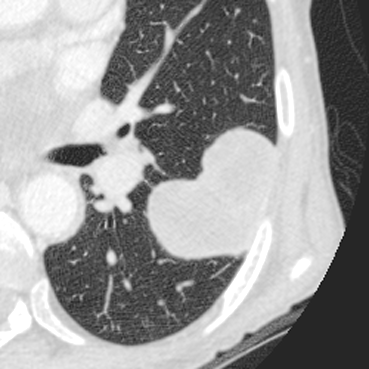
Chest CT, enlarged axial slice, lung window (level -500, width 1500 HU).
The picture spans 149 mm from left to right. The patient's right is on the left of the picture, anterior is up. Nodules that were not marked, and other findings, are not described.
This slice shows a solid mass of about 6.0 x 4.4 cm in the lung, abutting the pleura.